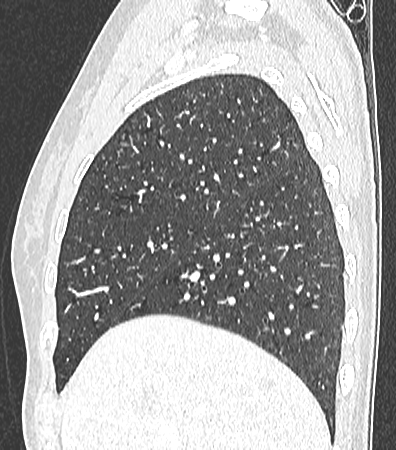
Chest CT, contrast-enhanced, sagittal reformat, lung window settings.
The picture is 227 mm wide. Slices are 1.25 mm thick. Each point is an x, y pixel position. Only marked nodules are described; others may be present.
- Findings: Nodule in the lung, about 4 mm.
- Position: (182, 155).
- Impression: Nodule in the lung, mean diameter 4 mm.